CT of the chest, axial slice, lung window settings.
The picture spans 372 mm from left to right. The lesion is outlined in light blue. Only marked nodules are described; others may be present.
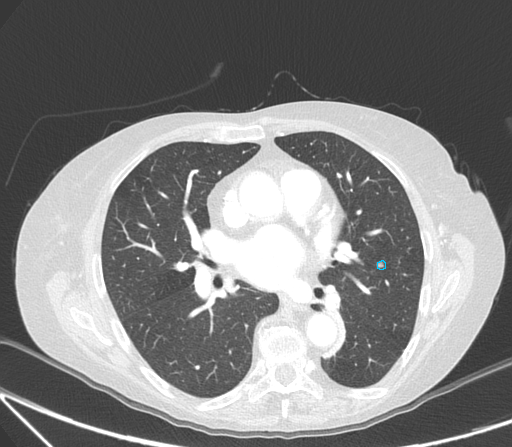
- Findings: A nodule is seen in the left mid zone, away from the chest wall; it measures about 6 mm on this slice.